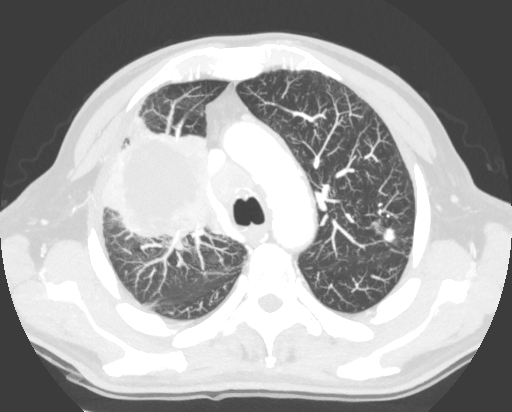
CT of the lungs, contrast-enhanced, axial maximum intensity projection, 11 mm slab, lung window settings.
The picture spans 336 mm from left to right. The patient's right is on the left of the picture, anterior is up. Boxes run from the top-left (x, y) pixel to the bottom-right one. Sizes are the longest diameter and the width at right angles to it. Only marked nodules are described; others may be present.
On this image: Solid nodule in the left upper lobe, about 11 x 8 mm. Location on the image: (383, 227) to (395, 242).
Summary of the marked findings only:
Solid nodule in the left upper lobe, 11 mm.